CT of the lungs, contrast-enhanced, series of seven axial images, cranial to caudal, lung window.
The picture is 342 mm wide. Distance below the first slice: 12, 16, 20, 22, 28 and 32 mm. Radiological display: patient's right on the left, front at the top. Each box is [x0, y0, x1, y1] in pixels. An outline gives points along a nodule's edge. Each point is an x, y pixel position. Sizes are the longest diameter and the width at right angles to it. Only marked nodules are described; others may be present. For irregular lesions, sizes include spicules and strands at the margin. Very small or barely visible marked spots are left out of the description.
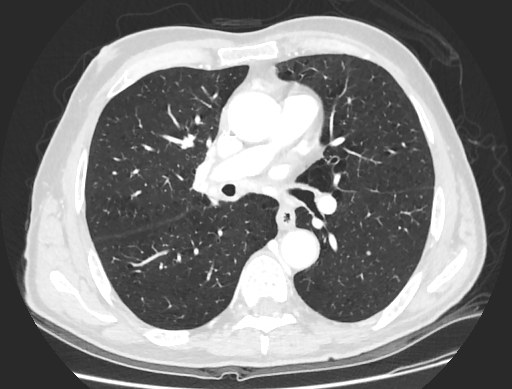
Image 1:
This slice shows a nodule of about 0.4 x 0.3 cm in the mid zone of the left lung, posteriorly, surrounded by aerated lung. It lies at (367, 253).
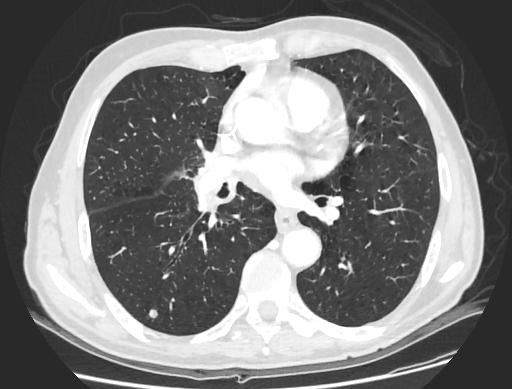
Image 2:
This slice shows a solid nodule of about 0.6 x 0.6 cm in the right mid lung, posteriorly, peripheral. It lies about 7 mm from the chest wall pleura. Location on the image: [149, 309, 157, 317].
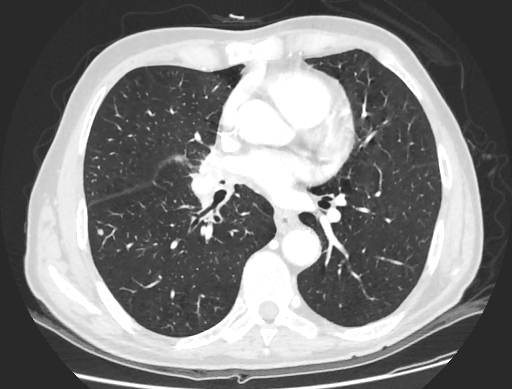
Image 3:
A nodule is seen in the right mid zone, close to the pleura; it measures about 0.5 x 0.4 cm on this slice. Distance to the pleura is about 7 mm. It lies at (101, 233).
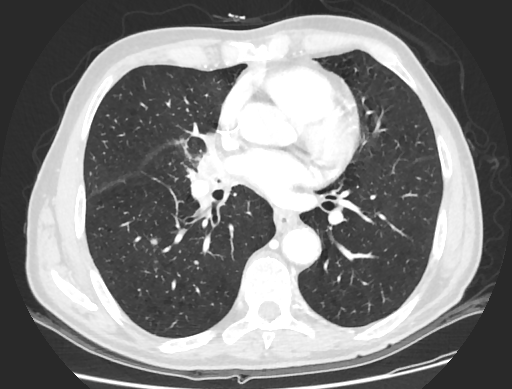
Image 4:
This slice shows at least two nodules. (1) 0.5 x 0.4 cm solid nodule in the right lung, at (153, 242). (2) 2.9 x 1.4 cm cluster of touching nodules or irregular nodule in the right lung, anterior, within [199, 135, 220, 177].
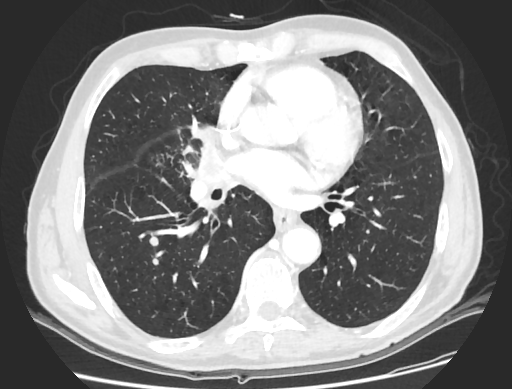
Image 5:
This slice shows at least two lesions. (1) 0.7 x 0.6 cm solid nodule in the right lung, away from the chest wall, within [150, 238, 158, 247]. (2) Group of merging nodules or irregular mass, 3.5 x 2.3 cm, in the right lung, anteriorly, within [198, 131, 228, 179].
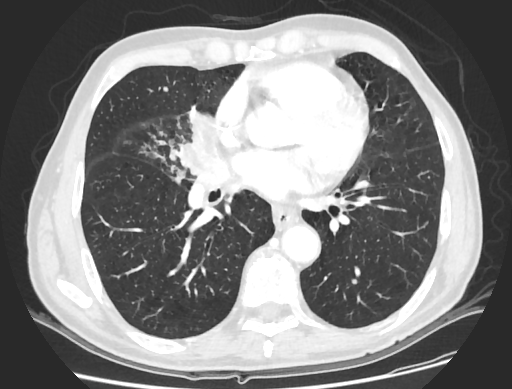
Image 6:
This slice shows a solid lesion of about 4.9 x 3.0 cm in the right lung, anteriorly. Position: [181, 116, 229, 185].
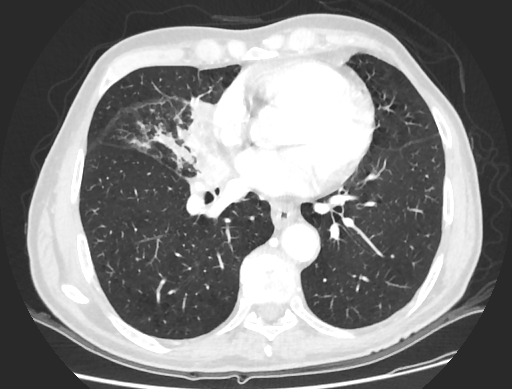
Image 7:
At least three lesions are seen on this slice. (1) 5.8 x 4.2 cm irregular mass or group of merging nodules in the right lung, anteriorly, outline 193,101 194,121 187,131 180,129 180,138 196,161 179,145 159,138 202,171 191,179 217,184 229,175 230,167 212,131 214,106. (2) 0.3 x 0.3 cm nodule, surrounded by aerated lung, at (251, 217). (3) 0.3 x 0.3 cm nodule in the left lung, posteriorly, surrounded by aerated lung, at (393, 256).
Conclusion: Multiple pulmonary lesions in both lungs.